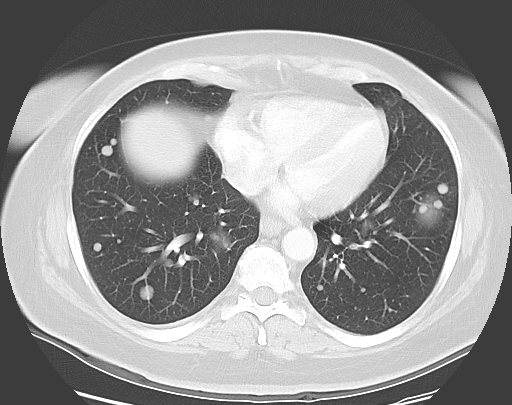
CT of the chest, axial image, lung window (level -600, width 1600 HU).
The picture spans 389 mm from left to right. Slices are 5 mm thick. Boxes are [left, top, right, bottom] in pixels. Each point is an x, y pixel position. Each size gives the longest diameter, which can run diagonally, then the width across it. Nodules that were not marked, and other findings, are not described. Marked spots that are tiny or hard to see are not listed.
- Findings: This slice shows at least nine nodules. (1) Nodule, 7 mm, in the right lower lung, close to the pleura, within [94, 244, 100, 252]. (2) Nodule, 10 by 9 mm, in the right lower lung, anterior, within [102, 145, 113, 157]. (3) 5 mm nodule in the right lower lung, anteriorly, within [110, 138, 116, 144]. (4) 4 mm nodule in the lower zone of the right lung, away from the chest wall, at (118, 240). (5) Nodule, 12 by 11 mm, in the right lower zone, posterior, surrounded by aerated lung, within [140, 284, 153, 299]. (6) Nodule, 4 mm, in the right lower lung, at (196, 202). (7) Nodule, 6 mm, in the lower zone of the right lung, anteriorly, within [205, 116, 211, 122]. (8) 6 mm nodule in the left lower lung, posterior, within [316, 286, 323, 292]. (9) Nodule, 5 mm, in the left lower zone, posteriorly, away from the chest wall, at (364, 290).